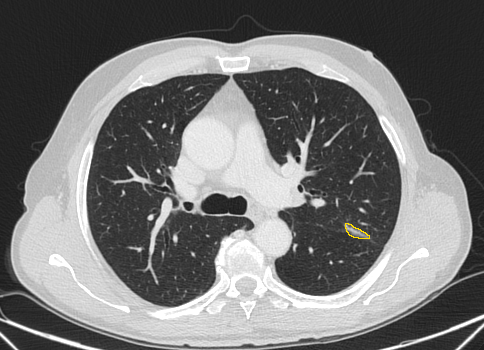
Chest CT, contrast-enhanced, axial slice, lung window.
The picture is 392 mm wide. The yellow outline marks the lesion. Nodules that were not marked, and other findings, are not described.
This slice shows an elongated opacity of about 21 by 7 mm in the left lung, posteriorly.